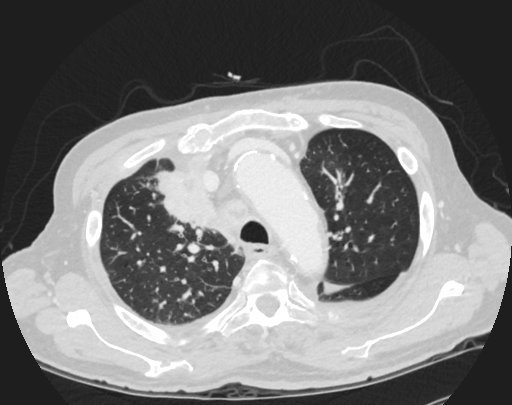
Chest CT, contrast-enhanced, seven axial slices from top to bottom, lung window.
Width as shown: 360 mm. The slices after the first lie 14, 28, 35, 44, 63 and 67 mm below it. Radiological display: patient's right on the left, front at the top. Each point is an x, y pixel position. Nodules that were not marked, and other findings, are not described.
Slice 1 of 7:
This slice shows a solid mass of about 52 by 34 mm in the right upper lobe, anterior. Location on the image: (186, 198).
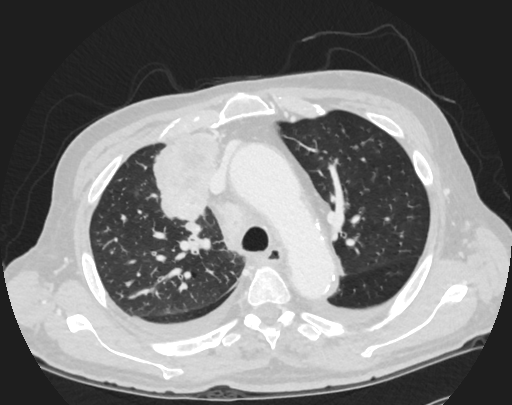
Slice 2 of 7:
There is a solid mass in the right upper lobe, anteriorly, measuring about 65 by 45 mm. Location on the image: (183, 172).
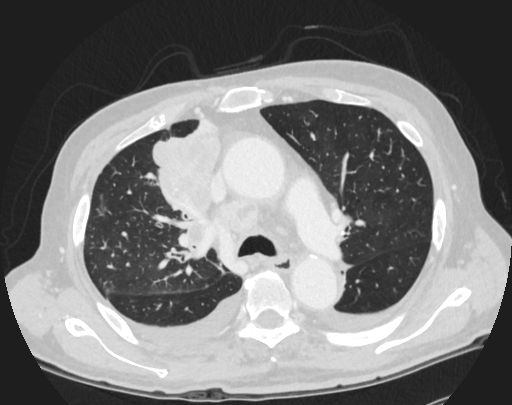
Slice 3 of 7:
This slice shows a solid mass of about 88 by 46 mm in the right upper lobe, anterior. Location on the image: (187, 164).
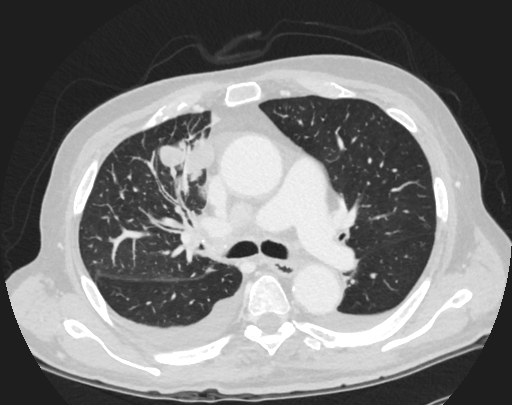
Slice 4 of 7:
There is a solid nodule in the right upper lobe, anteriorly, measuring about 28 by 19 mm. It lies at (201, 159).
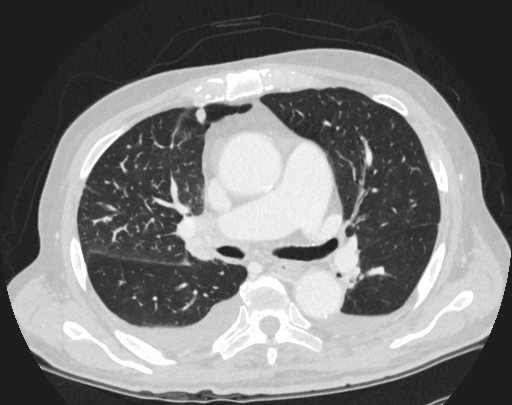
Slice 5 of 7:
This slice shows an oval solid nodule of about 10 by 6 mm in the right lung, anterior. It is of uniform soft-tissue density and hides the vessels within it. It lies at (201, 115).
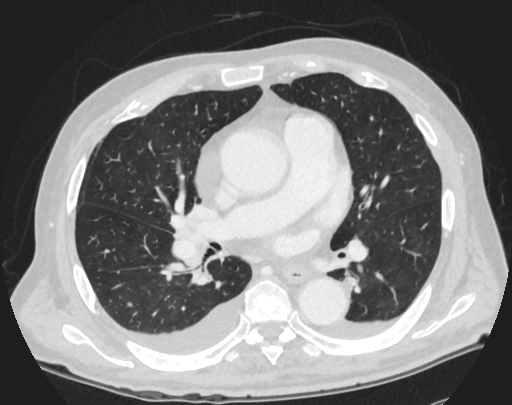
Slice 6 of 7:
A nodule is seen in the right lung, posteriorly; it measures about 4 mm on this slice. It is larger on the slices below. Position: (130, 305).
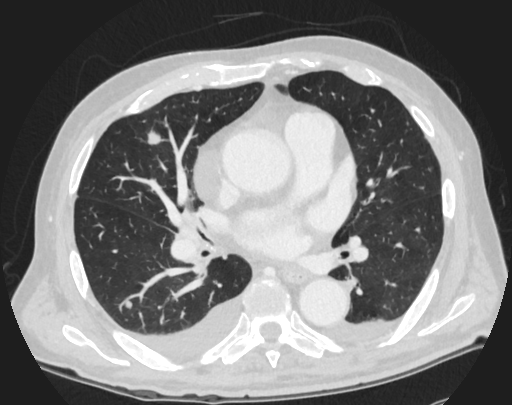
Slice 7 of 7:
Two nodules are seen on this slice. (1) 4 mm nodule in the right lung, posteriorly, at (129, 305). (2) 9 mm solid nodule in the right lung, anteriorly, at (153, 139).
Conclusion: Multiple pulmonary lesions in the right lung.